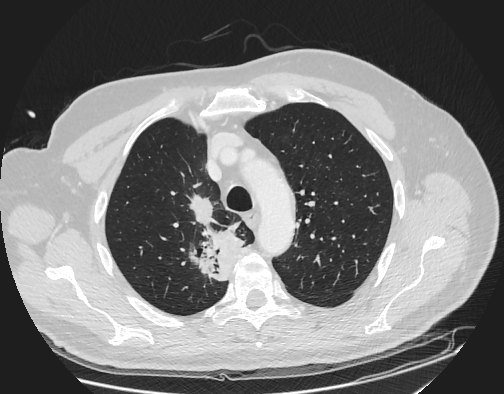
Chest CT, contrast-enhanced, axial slice through the upper lungs, lung window.
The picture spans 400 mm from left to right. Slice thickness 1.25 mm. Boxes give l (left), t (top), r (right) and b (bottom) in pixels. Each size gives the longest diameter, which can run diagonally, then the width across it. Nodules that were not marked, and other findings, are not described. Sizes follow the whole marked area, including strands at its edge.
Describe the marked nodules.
At least two lesions are seen on this slice. (1) 24 x 18 mm solid nodule in the right upper lobe, against the mediastinum or hilum, within l=190, t=196, r=212, b=225. (2) 49 x 36 mm group of merging nodules or irregular mass in the right upper lobe, against the mediastinum or hilum, within l=200, t=223, r=245, b=281.